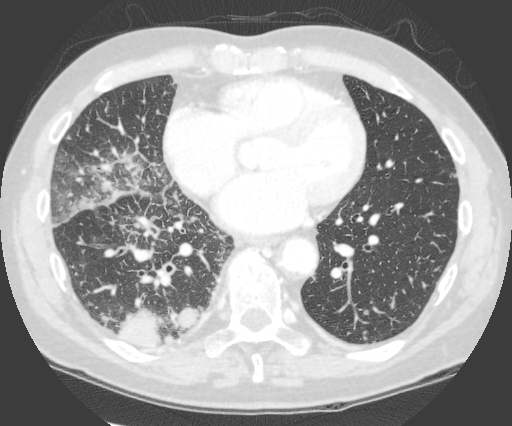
CT of the chest with intravenous contrast, an overview slice, then enlarged views.
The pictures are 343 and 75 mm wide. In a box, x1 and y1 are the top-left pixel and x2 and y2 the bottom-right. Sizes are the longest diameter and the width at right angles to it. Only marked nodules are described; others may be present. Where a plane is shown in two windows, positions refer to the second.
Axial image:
Solid lung nodule in the right lower lobe, posterior, about 16 x 12 mm. Location on the image: x1=178 y1=308 x2=197 y2=326.
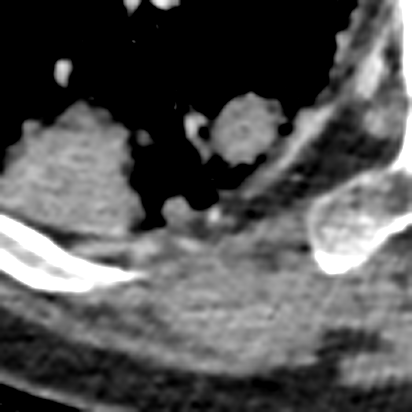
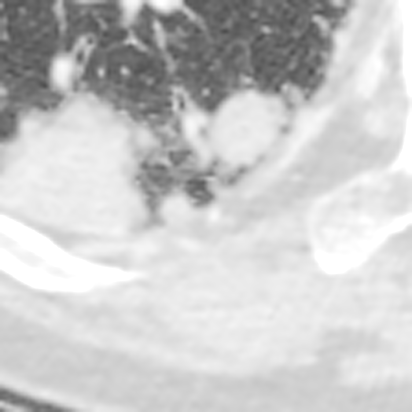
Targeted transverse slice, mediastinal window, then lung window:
At this level it is about 16 x 12 mm. It is of uniform soft-tissue density and hides the vessels within it. On the soft-tissue window it remains visible, about 60 HU. Its bounding box is x1=211 y1=92 x2=282 y2=161.
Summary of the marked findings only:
Solid lung nodule in the right lower lobe, up to 16 mm on these images.